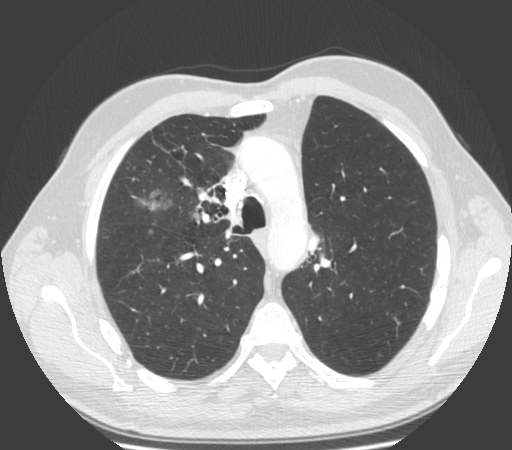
CT of the chest with intravenous contrast, four axial slices from top to bottom, lung window.
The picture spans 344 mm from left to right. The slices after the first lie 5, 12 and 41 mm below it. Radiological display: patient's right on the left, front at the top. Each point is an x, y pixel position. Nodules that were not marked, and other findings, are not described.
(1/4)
There is a subsolid nodule in the right lung, surrounded by aerated lung, measuring about 2.5 x 1.5 cm. Position: (157, 200).
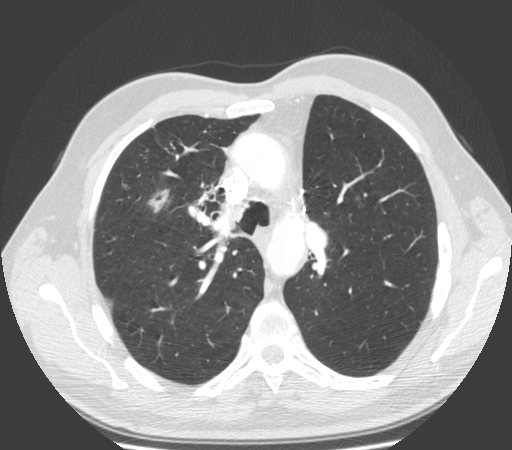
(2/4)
About 1.8 x 1.1 cm here. It lies at (157, 203).
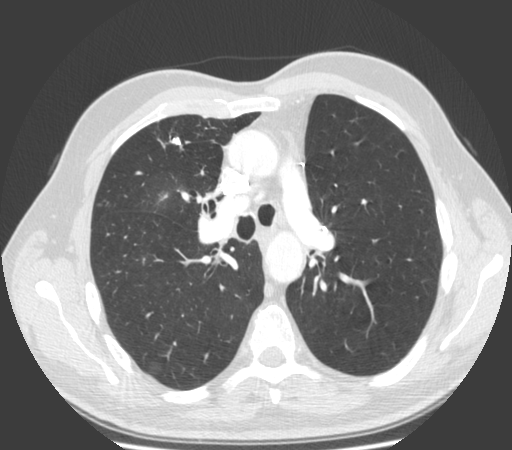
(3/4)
The nodule measures about 0.8 x 0.6 cm here. It is larger on the slices above. It lies at (163, 195).
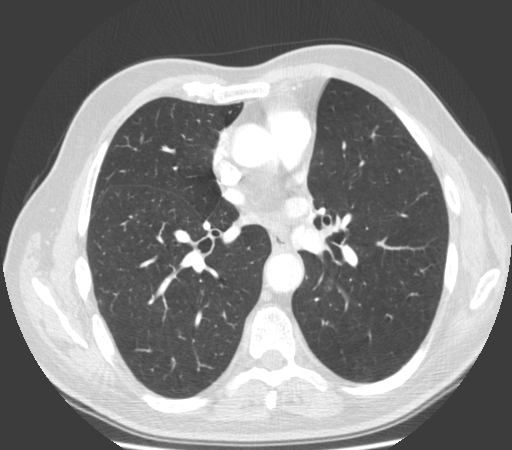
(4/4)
No nodule is recorded at this level.
Conclusion: Subsolid nodule in the right lung, up to 2.5 cm on these images.